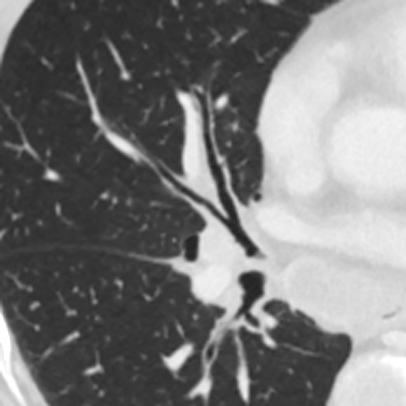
Chest CT, series of five magnified axial images, cranial to caudal, lung window (level -450, width 1500 HU).
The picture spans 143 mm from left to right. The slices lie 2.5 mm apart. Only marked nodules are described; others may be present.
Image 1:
A solid mass is seen in the lung; it measures about 18 x 13 mm on this slice.
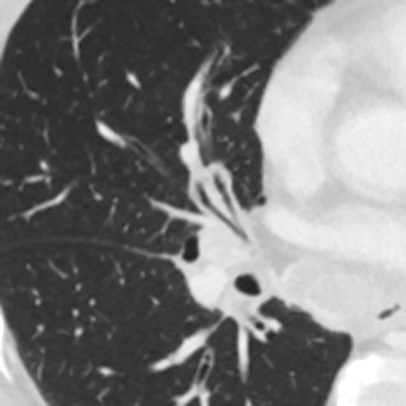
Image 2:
This slice shows a solid mass of about 16 x 13 mm in the lung.
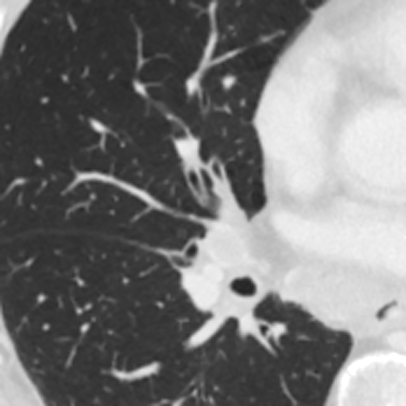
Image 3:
A solid mass is seen in the lung, against the mediastinum or hilum; it measures about 24 x 16 mm on this slice. It is of uniform soft-tissue density and hides the vessels within it.
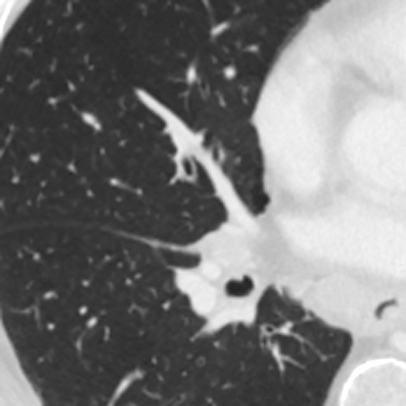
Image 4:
This slice shows a solid mass of about 20 x 13 mm in the lung.
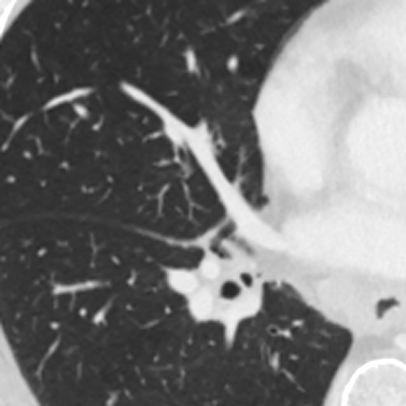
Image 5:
A solid mass is seen in the lung; it measures about 11 x 8 mm on this slice.
Summary: Solid mass in the lung, up to 24 mm on these images.